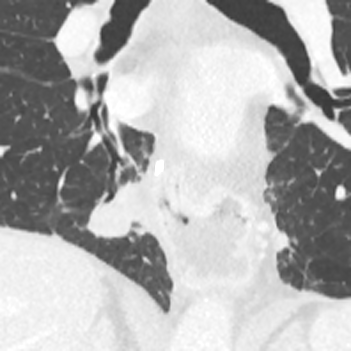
CT of the chest, targeted coronal reformat, lung window settings.
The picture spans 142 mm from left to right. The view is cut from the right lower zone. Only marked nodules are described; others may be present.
This plane shows a solid lung nodule of about 2.8 x 1.9 cm in the right lower zone.